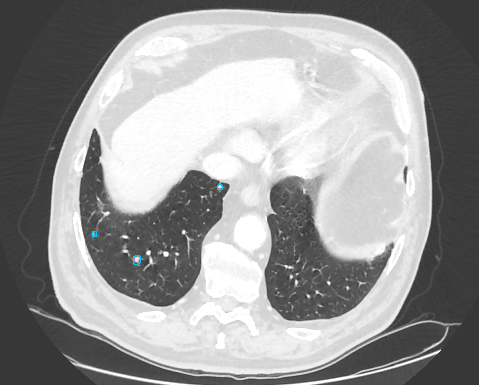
Chest CT, contrast-enhanced, axial image, lung window (level -600, width 1500 HU).
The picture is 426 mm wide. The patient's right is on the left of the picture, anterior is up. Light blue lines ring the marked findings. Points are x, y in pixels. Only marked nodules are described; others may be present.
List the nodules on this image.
This slice shows three pulmonary nodules. (1) Nodule, 4 mm, in the right lower zone, peripheral, at (94, 233). (2) Nodule, 8 by 6 mm, in the lower zone of the right lung, posteriorly, surrounded by aerated lung, at (136, 259). (3) Nodule, 4 mm, in the right lower zone, at (219, 187).